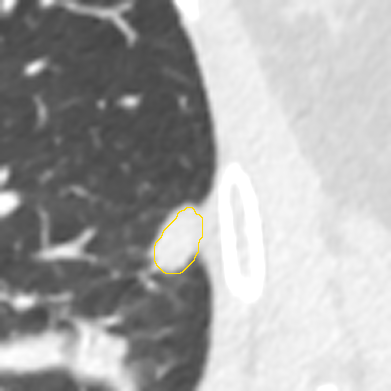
Thoracic CT, axial image, magnified, lung window (level -600, width 1500 HU).
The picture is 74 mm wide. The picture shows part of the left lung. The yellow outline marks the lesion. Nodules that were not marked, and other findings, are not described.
Findings: This slice shows a solid pulmonary nodule of about 1.3 x 0.8 cm in the left lung.